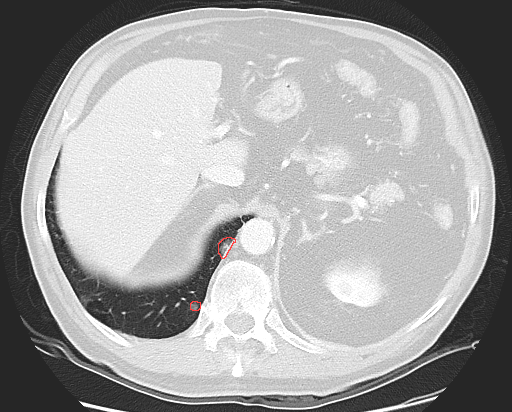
Thoracic CT, axial image, lung window (level -500, width 1500 HU).
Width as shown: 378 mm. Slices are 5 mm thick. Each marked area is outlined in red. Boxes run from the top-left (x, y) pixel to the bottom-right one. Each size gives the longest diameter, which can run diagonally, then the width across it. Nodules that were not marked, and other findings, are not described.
{"findings": "Two nodules are seen on this slice. (1) 7 mm nodule in the right basal lung, posterior, abutting the pleura, within (191, 302) to (199, 309). (2) 16 x 9 mm nodule in the right basal lung, within (219, 238) to (234, 257)."}